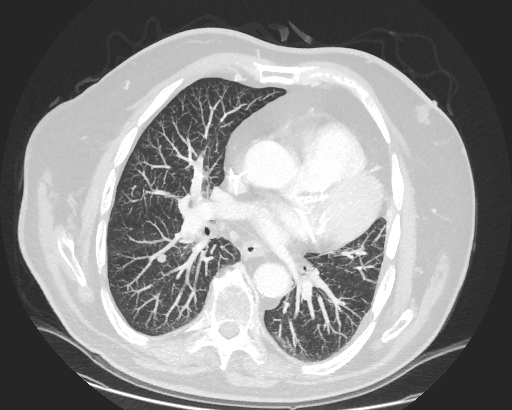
Thoracic CT with intravenous contrast, 10 mm axial MIP, lung window.
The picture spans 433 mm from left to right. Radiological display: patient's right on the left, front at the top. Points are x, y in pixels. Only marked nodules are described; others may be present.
Findings: This projection shows a solid nodule of about 8 mm in the mid zone of the right lung. It lies at (162, 259).
IMPRESSION: Solid nodule in the right mid zone, 8 mm.